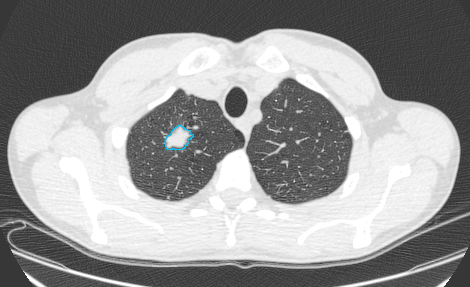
CT of the lungs, axial slice, lung window (level -600, width 1500 HU).
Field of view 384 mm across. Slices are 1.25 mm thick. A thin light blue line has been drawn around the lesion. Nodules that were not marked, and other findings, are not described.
A solid nodule is seen in the right lung; it measures about 23 x 18 mm on this slice.